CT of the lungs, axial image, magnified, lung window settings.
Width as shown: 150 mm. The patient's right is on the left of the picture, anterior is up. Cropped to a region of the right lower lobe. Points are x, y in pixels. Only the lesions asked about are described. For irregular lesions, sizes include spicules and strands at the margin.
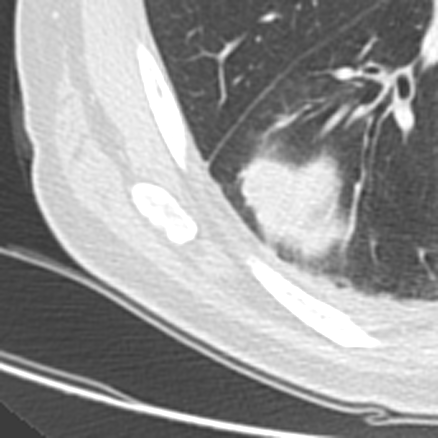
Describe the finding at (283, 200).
Solid lung mass in the right lower lobe, about 38 by 30 mm.